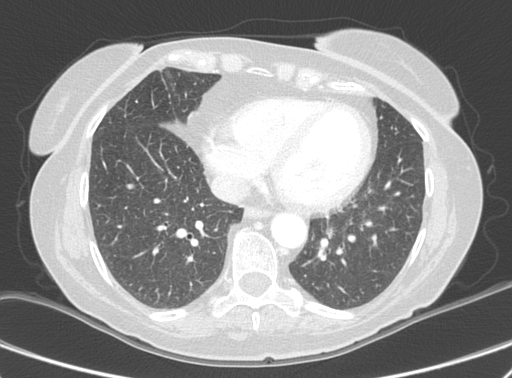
Thoracic CT, contrast-enhanced, axial slice at the level of the lower lung zones, lung window settings.
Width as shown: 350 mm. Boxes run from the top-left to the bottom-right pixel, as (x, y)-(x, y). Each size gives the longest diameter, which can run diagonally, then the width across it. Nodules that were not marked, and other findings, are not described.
FINDINGS: A pulmonary nodule is seen in the lower zone of the left lung; it measures about 0.8 x 0.5 cm on this slice. Location on the image: (327, 227)-(333, 238).